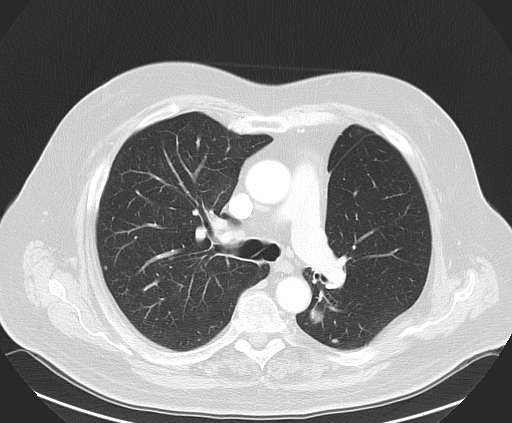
CT of the chest, contrast-enhanced, transverse slice, lung window settings.
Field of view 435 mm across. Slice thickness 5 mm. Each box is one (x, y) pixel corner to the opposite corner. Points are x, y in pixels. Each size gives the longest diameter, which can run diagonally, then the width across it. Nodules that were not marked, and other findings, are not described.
Description: There are three pulmonary nodules on this slice. (1) Lung nodule, 4 mm, in the right lung, at (105, 268). (2) Solid lung nodule, 13 x 9 mm, in the left mid lung, posterior, within (310, 309) to (323, 322). (3) 6 x 3 mm lung nodule in the left lung, posterior, close to the pleura, within (331, 339) to (337, 342).
IMPRESSION: Multiple pulmonary nodules in both lungs, up to 13 mm here.